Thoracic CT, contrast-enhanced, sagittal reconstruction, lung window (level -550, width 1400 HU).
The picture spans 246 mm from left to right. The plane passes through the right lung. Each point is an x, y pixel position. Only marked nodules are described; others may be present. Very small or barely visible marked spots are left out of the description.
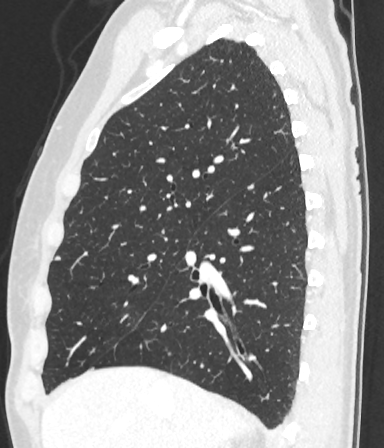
At least three nodules are seen on this plane. (1) 4 mm pulmonary nodule in the right lung, anteriorly, at (58, 258). (2) Pulmonary nodule, 3 mm, in the right mid lung, at (163, 231). (3) 4 mm pulmonary nodule in the right mid zone, posterior, at (251, 186).